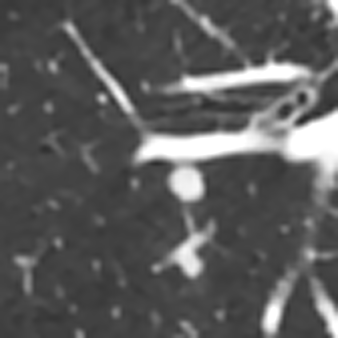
CT of the chest, targeted axial slice, lung window (level -550, width 1400 HU).
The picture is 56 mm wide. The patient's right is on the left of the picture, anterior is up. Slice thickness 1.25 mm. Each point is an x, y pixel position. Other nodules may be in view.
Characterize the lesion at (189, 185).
Solid nodule in the lung, away from the chest wall, about 6 mm. It is of uniform soft-tissue density and hides the vessels within it.